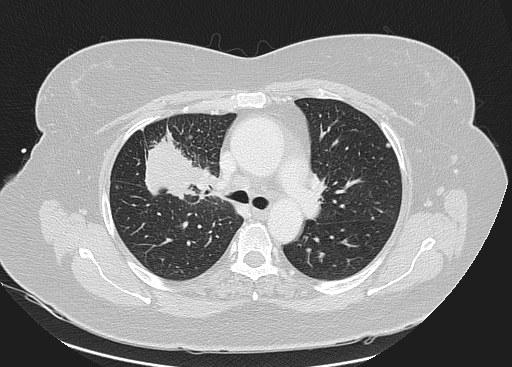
Chest CT with intravenous contrast, transverse slice, lung window.
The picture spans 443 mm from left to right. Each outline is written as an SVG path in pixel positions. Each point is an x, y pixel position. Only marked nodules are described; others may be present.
There are four pulmonary lesions on this slice. (1) Pulmonary nodule, 0.5 x 0.4 cm, in the right lung, close to the pleura, at (117, 186). (2) Solid lung mass, 6.3 x 5.3 cm, in the right lung, outline M164 136L148 153L146 167V186L148 190L156 197L164 190L167 194L182 199L186 194L196 195L190 186L191 184L203 197L210 175L194 165Z. (3) 0.5 x 0.4 cm pulmonary nodule in the right lung, anterior, surrounded by aerated lung, at (190, 137). (4) 0.5 x 0.4 cm pulmonary nodule in the left lung, anterior, in contact with the chest wall pleura, at (388, 145).